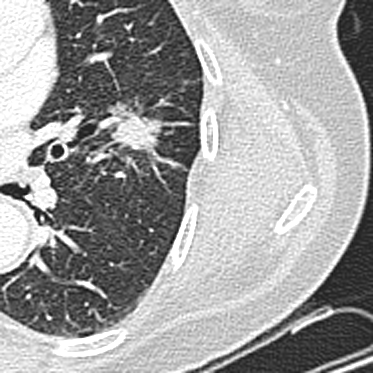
Chest CT, six enlarged axial slices from top to bottom, lung window settings.
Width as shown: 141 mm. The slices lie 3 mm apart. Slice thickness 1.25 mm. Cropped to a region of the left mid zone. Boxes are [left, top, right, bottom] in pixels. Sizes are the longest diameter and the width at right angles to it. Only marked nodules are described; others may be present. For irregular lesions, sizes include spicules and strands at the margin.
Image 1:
A solid mass is seen in the mid zone of the left lung; it measures about 18 by 13 mm on this slice. It lies within [113, 116, 159, 148].
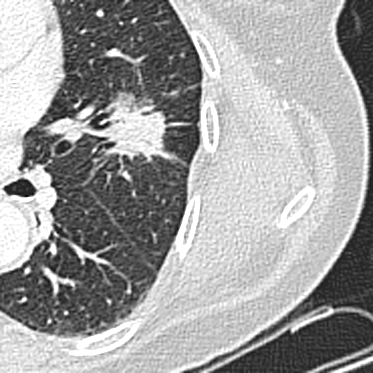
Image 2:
Solid mass in the mid zone of the left lung, about 28 by 25 mm. Location on the image: [103, 102, 167, 158].
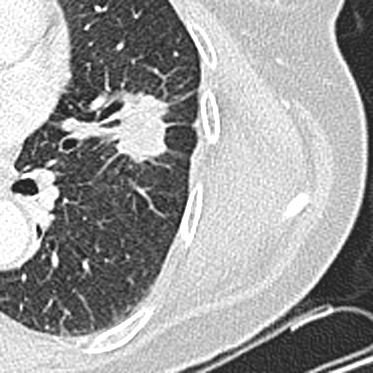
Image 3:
There is a solid mass in the left mid lung, close to the pleura, measuring about 26 by 18 mm. Its bounding box is [117, 93, 166, 161].
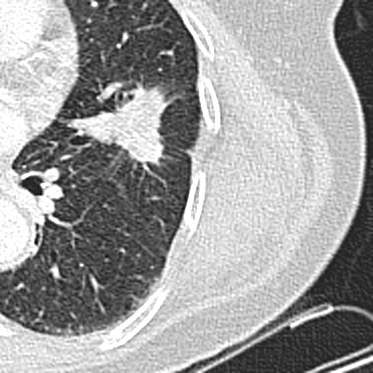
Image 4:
A solid mass is seen in the left mid lung, peripheral; it measures about 37 by 29 mm on this slice. It is dense throughout, with no ground-glass part. Position: [70, 88, 165, 162].
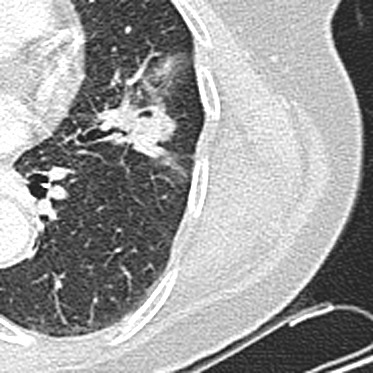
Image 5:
Solid mass in the left mid zone, about 29 by 19 mm. Position: [99, 101, 174, 156].
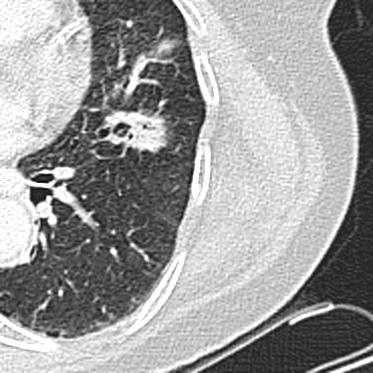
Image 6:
Solid mass in the left mid lung, about 18 by 17 mm. Location on the image: [125, 112, 162, 150].
Conclusion: Solid mass in the mid zone of the left lung, up to 37 mm on these images.